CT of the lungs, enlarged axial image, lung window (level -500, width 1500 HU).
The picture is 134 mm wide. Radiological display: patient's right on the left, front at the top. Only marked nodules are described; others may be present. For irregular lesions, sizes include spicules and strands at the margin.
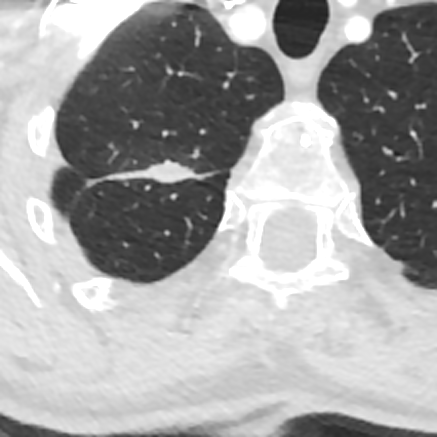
Elongated opacity in the lung, about 39 x 8 mm. It is larger on the slices below.